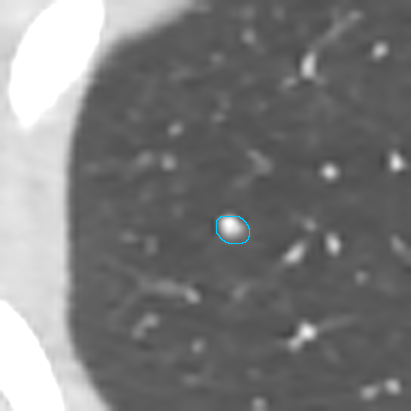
Chest CT, axial slice, magnified, lung window.
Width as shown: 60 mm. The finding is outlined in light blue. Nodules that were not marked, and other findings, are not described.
On this image: Nodule in the lung, away from the chest wall, about 0.5 x 0.4 cm.
IMPRESSION: Nodule in the lung, 0.5 cm.